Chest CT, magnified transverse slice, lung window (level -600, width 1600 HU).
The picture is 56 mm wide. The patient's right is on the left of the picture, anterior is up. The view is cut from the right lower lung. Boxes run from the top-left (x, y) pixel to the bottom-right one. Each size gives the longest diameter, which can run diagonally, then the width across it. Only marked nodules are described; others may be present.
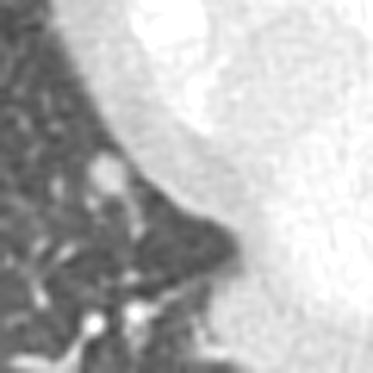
This slice shows a solid lung nodule of about 0.6 x 0.6 cm in the right lower lung. This slice passes near its upper edge. Its bounding box is (94, 162) to (130, 192).